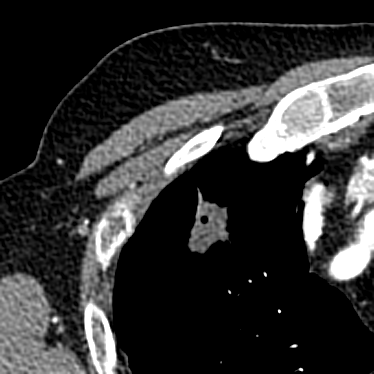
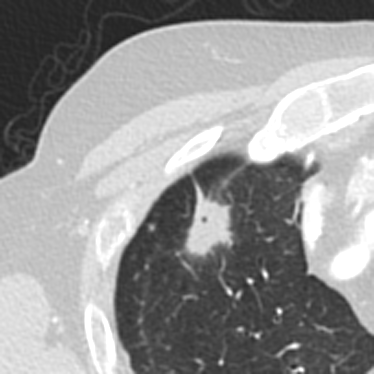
CT of the chest, one nodule in several planes.
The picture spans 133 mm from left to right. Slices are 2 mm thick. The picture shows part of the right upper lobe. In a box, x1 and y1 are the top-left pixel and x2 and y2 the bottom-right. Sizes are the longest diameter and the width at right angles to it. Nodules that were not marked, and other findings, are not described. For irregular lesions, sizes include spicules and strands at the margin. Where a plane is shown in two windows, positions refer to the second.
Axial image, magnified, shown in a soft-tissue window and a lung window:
There is a solid nodule in the right upper lobe, close to the pleura, measuring about 26 x 16 mm. It lies about 5 mm from the chest wall pleura. Position: x1=188 y1=185 x2=233 y2=257.
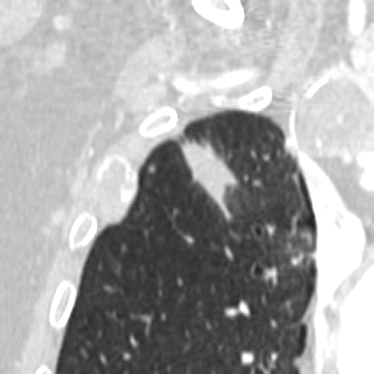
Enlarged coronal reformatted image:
It measures about 23 x 14 mm on this plane. Location on the image: x1=183 y1=146 x2=236 y2=196.
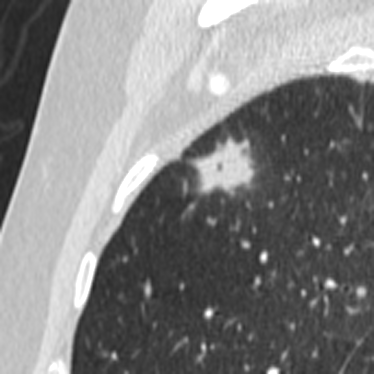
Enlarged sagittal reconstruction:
At this level it is about 24 x 18 mm. Location on the image: x1=198 y1=146 x2=253 y2=193.
IMPRESSION: Solid nodule in the right upper lobe. It has a volume of about 3 mL and a craniocaudal extent of 18 mm.